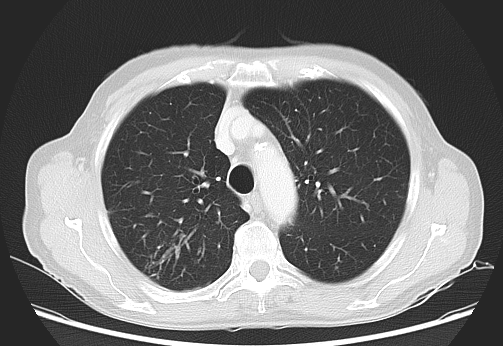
CT of the lungs with intravenous contrast, transverse slice, lung window (level -500, width 1500 HU).
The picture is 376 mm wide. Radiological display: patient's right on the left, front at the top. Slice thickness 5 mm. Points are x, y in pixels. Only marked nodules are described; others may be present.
A nodule is seen in the upper zone of the left lung, posteriorly, close to the pleura; it measures about 4 mm on this slice. Distance to the pleura is about 9 mm. It lies at (337, 267).